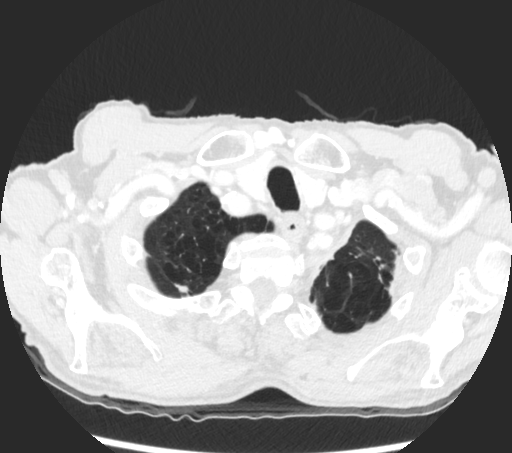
Chest CT, series of five axial images, cranial to caudal, lung window (level -550, width 1400 HU).
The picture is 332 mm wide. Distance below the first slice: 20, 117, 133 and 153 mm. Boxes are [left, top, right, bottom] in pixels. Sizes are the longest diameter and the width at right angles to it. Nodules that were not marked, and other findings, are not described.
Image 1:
This slice shows a solid nodule of about 6 x 3 mm in the right upper lobe, posterior. It is larger on the slices above. Its bounding box is [179, 287, 187, 291].
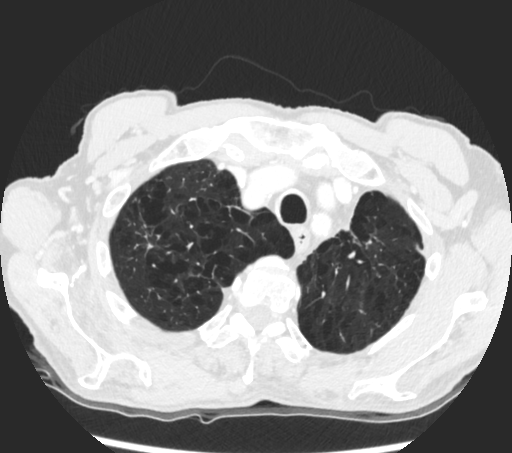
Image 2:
No marked nodule on this slice.
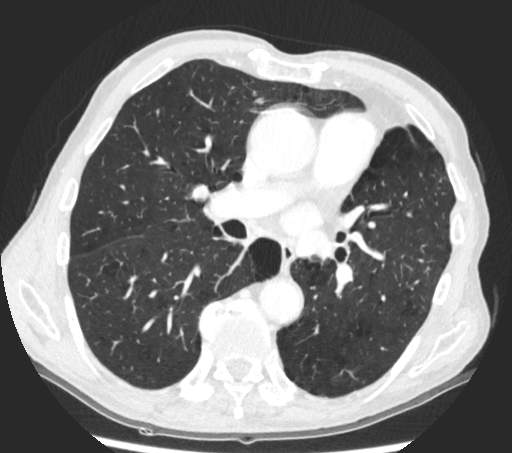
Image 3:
No marked nodule on this slice.
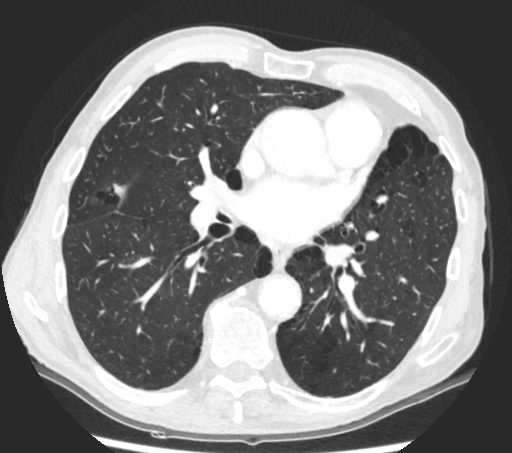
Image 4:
This slice shows a solid nodule of about 10 x 8 mm in the right lung, surrounded by aerated lung. Position: [114, 184, 127, 196].
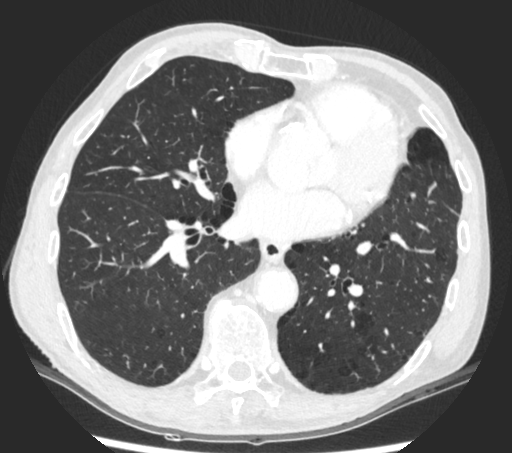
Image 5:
No nodule is marked on this slice.
Conclusion: These slices show two nodules in the right lung.